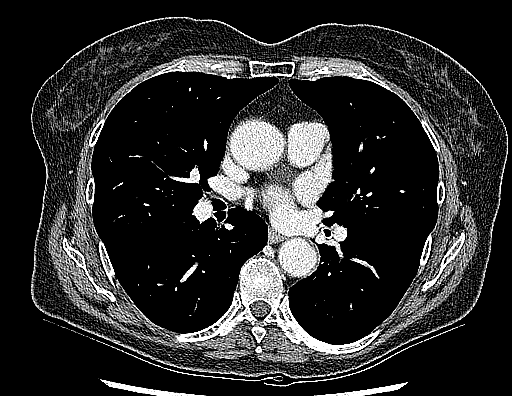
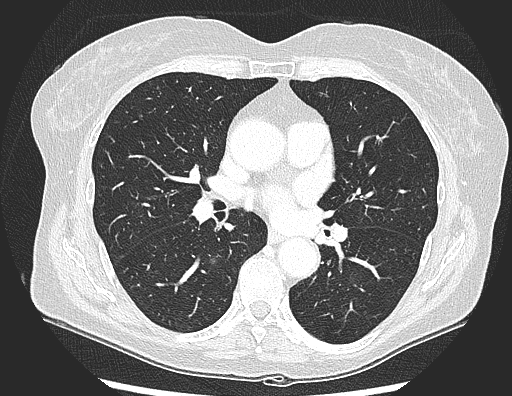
Chest CT, contrast-enhanced, axial slice, mediastinal window, then lung window.
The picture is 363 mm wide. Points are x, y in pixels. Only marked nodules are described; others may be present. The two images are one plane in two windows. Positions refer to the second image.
{"findings": "A pulmonary nodule is seen in the right mid zone, posteriorly, surrounded by aerated lung; it measures about 6 x 4 mm on this slice.", "position": "(213, 261).", "impression": "Right mid zone: pulmonary nodule, mean diameter 5 mm."}